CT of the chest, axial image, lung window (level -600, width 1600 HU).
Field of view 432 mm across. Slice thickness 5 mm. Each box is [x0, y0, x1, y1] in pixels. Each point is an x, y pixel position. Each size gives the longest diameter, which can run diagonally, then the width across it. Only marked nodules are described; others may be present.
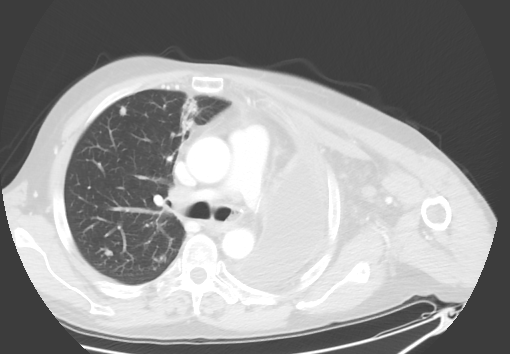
Findings: Three nodules are seen on this slice. (1) 0.8 x 0.6 cm nodule in the right lung, posterior, peripheral, within [105, 250, 113, 256]. (2) 0.8 x 0.7 cm nodule in the right lung, anterior, subpleural, within [120, 106, 126, 115]. (3) 0.5 x 0.4 cm nodule, anterior, at (173, 135).
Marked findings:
Three pulmonary nodules, the largest 0.8 cm on this slice.